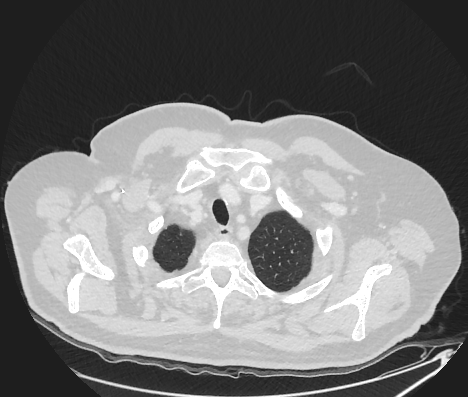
Thoracic CT, contrast-enhanced, series of five axial images, cranial to caudal, lung window (level -450, width 1500 HU).
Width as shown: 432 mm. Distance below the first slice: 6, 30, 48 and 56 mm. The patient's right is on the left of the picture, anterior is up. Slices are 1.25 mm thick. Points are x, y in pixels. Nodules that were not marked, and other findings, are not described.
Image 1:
No nodule is recorded at this level.
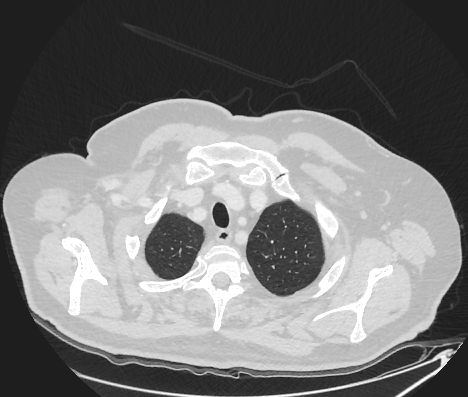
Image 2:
No nodule is recorded at this level.
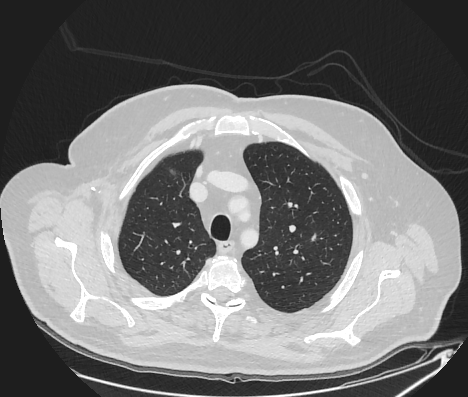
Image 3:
Solid nodule in the left upper lobe, about 5 x 3 mm. It is larger on the slices above. Location on the image: (314, 238).
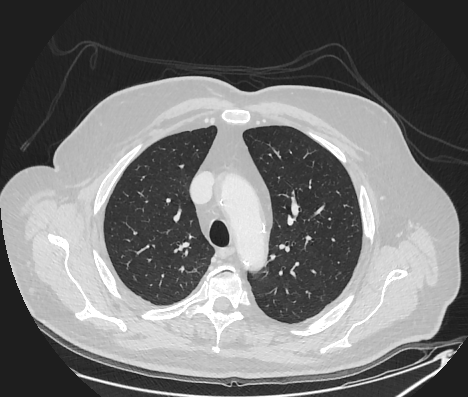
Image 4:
No nodule is marked on this slice.
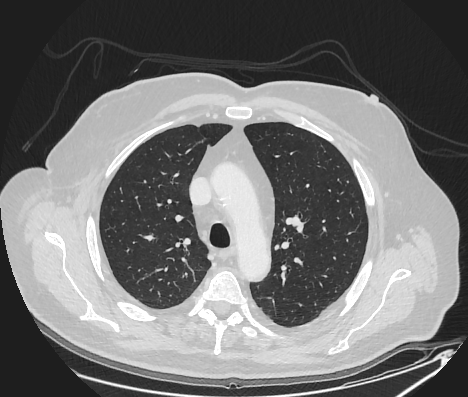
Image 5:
A nodule is seen in the left upper lobe, subpleural; it measures about 3 mm on this slice. Location on the image: (348, 182).
IMPRESSION: These slices show two nodules in the left lung.